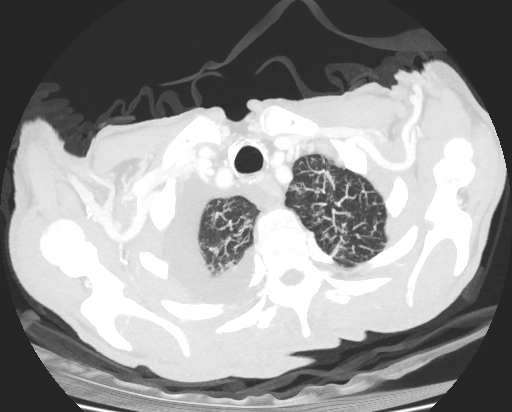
CT of the lungs, contrast-enhanced, axial maximum intensity projection, 10 mm slab, lung window.
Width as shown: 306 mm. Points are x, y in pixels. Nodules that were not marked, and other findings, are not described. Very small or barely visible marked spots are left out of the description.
Findings: This projection shows at least three nodules. (1) Nodule, 7 by 4 mm, at (297, 188). (2) Nodule, 4 mm, in the left apical zone, at (327, 235). (3) 5 by 3 mm nodule in the left apical zone, at (346, 213).
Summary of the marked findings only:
Multiple pulmonary nodules, up to 7 mm here.